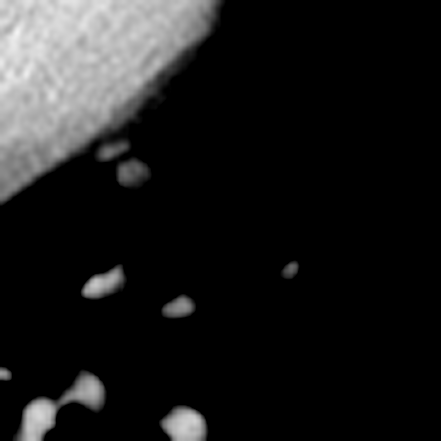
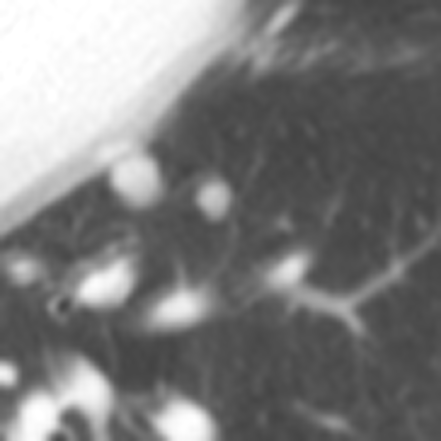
Thoracic CT, targeted transverse slice, shown in a soft-tissue window and a lung window.
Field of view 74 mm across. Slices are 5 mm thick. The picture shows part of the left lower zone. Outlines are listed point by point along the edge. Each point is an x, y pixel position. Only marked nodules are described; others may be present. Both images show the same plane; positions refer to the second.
On this image: This slice shows three pulmonary nodules. (1) 7 mm nodule in the left lung, outline 33,254 10,264 10,287 24,295 36,294 43,280 42,263. (2) Nodule, 11 x 9 mm, in the lower zone of the left lung, outline 125,150 116,159 117,196 128,212 151,212 164,194 163,171 151,155. (3) Nodule, 6 mm, in the left lung, away from the chest wall, outline 213,179 199,186 195,211 207,217 227,208 226,190.
Summary: Multiple pulmonary nodules, up to 11 mm here.